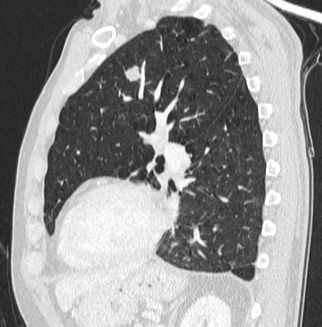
Chest CT, contrast-enhanced, sagittal reformatted image, lung window.
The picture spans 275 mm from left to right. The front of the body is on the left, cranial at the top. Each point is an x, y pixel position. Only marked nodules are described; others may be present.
A solid nodule is seen in the upper lobe, anteriorly; it measures about 16 x 14 mm on this plane. It is of uniform soft-tissue density and hides the vessels within it. Position: (132, 74).